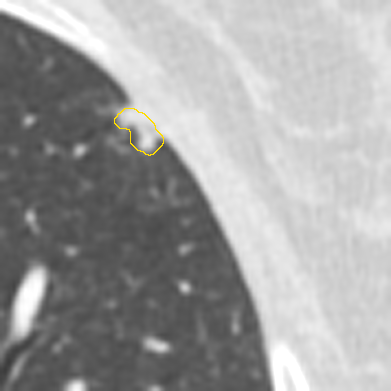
CT of the chest, enlarged transverse slice, lung window.
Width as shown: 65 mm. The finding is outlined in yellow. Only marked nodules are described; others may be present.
Description: A solid nodule is seen in the lung, against the costal pleura; it measures about 8 x 5 mm on this slice.